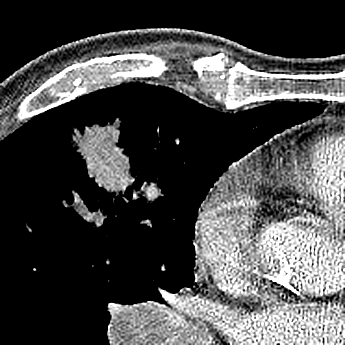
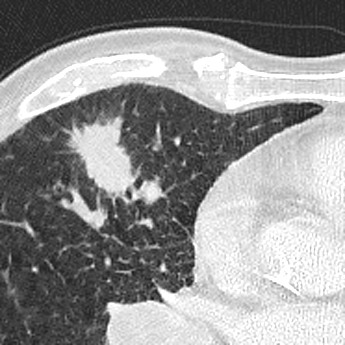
CT of the lungs, multiplanar views of a mass.
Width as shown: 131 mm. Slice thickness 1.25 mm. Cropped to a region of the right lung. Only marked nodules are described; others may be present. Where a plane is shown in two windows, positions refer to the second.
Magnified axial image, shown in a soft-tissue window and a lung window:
There is a solid mass in the right lung, close to the pleura, measuring about 32 by 25 mm. It is dense throughout, with no ground-glass part. It is of soft-tissue attenuation, about 70 HU.
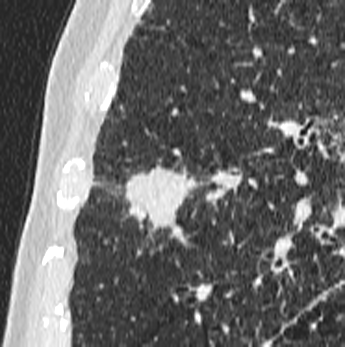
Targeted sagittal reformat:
Solid mass in the right lung, about 30 by 25 mm.
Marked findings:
Solid mass in the right lung. It measures 32 by 25 mm on its widest slice and 22 mm from top to bottom, volume about 6.2 mL.